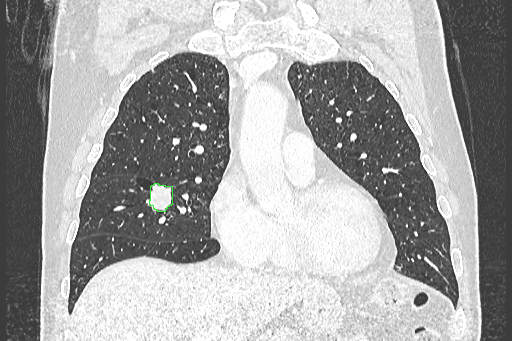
Chest CT, coronal reformat, lung window settings.
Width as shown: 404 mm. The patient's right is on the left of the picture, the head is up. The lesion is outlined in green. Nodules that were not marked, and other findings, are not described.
There is a solid mass in the right lung, measuring about 22 x 20 mm.